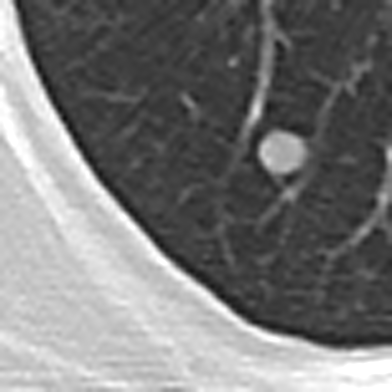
Thoracic CT, targeted axial image, lung window.
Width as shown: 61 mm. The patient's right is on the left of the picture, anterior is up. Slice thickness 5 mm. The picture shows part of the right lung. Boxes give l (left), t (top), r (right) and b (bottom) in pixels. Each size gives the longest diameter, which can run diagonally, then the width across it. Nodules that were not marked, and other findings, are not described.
On this image: This slice shows a nodule of about 7 mm in the right lung, surrounded by aerated lung. It lies within l=265, t=137, r=304, b=172.